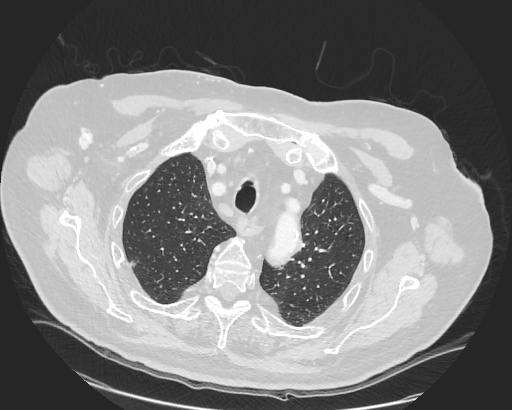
CT of the lungs, contrast-enhanced, series of four axial images, cranial to caudal, lung window (level -500, width 1500 HU).
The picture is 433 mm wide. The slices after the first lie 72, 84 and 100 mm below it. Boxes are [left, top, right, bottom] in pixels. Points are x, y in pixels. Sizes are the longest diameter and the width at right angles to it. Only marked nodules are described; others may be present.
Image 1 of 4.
There is a pulmonary nodule in the right upper zone, posteriorly, measuring about 4 mm. It lies at (132, 264).
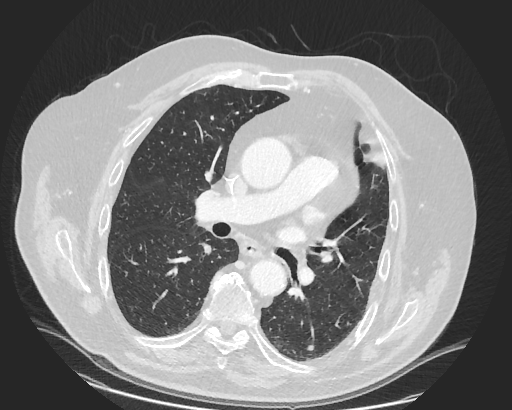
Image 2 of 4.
There is a pulmonary nodule in the left lung, posterior, subpleural, measuring about 4 mm. Position: (311, 347).
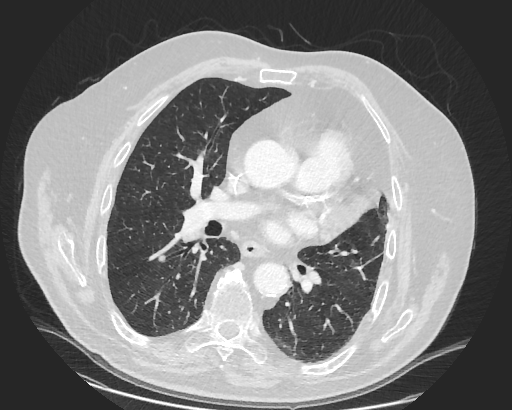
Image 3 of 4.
There is a solid pulmonary nodule in the right mid zone, measuring about 7 by 5 mm. It lies within [159, 256, 165, 262].
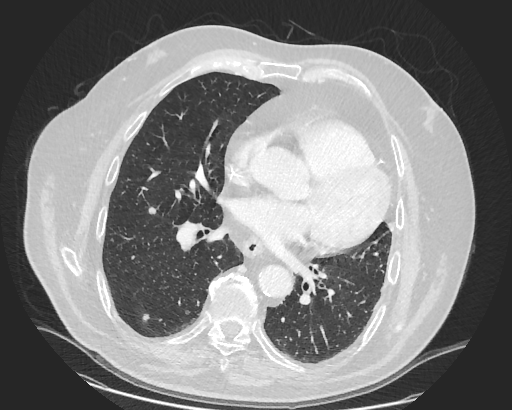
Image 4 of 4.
There are two pulmonary nodules on this slice. (1) 5 mm pulmonary nodule in the right lung, posterior, at (146, 317). (2) 6 mm solid pulmonary nodule in the right lung, surrounded by aerated lung, at (152, 211).
Summary: Multiple pulmonary nodules in both lungs.